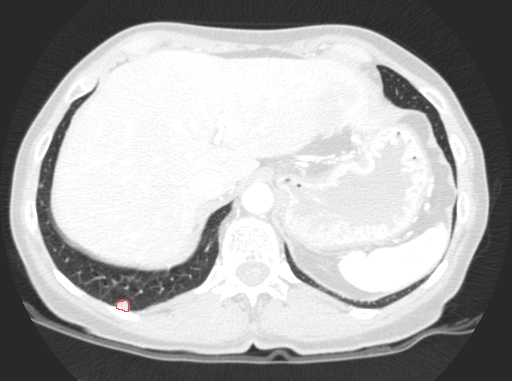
CT of the chest, axial image, lung window settings.
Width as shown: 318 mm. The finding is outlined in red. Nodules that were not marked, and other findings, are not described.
Description: Solid pulmonary nodule in the right basal lung, posterior, abutting the pleura, about 8 mm. It is of uniform soft-tissue density and hides the vessels within it.
Conclusion: Right basal lung: solid pulmonary nodule, 7 mm in average diameter.